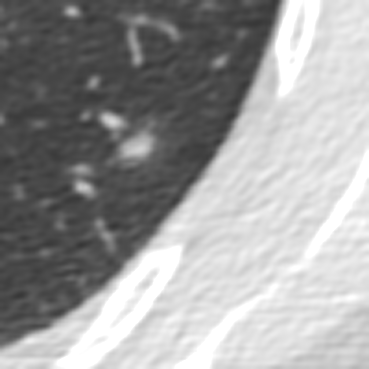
Chest CT, enlarged axial slice, lung window (level -500, width 1500 HU).
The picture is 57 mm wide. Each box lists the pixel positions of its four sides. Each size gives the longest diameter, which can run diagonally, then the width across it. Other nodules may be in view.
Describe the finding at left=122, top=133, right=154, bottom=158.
Nodule in the lung, close to the pleura, about 6 by 4 mm.